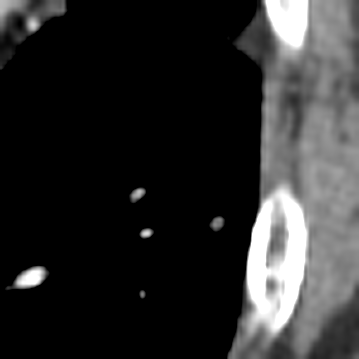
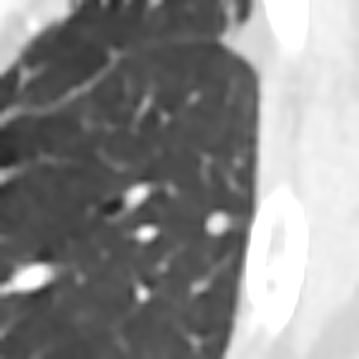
Thoracic CT, one pulmonary nodule in several planes.
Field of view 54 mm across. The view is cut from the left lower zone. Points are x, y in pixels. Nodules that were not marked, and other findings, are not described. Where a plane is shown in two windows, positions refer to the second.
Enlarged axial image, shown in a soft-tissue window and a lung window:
This slice shows a pulmonary nodule of about 4 mm in the left lower lung, subpleural. It lies at (221, 224).
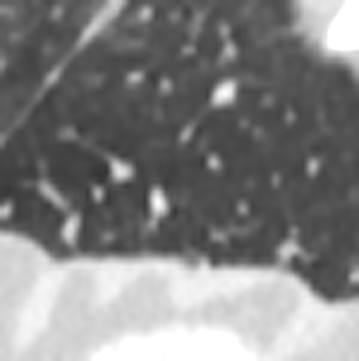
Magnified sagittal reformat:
This plane shows a pulmonary nodule of about 5 x 3 mm in the left lower zone. It lies at (225, 96).
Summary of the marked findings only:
Pulmonary nodule in the left lower zone. It has a volume of about 41 mm³ and a craniocaudal extent of 4 mm.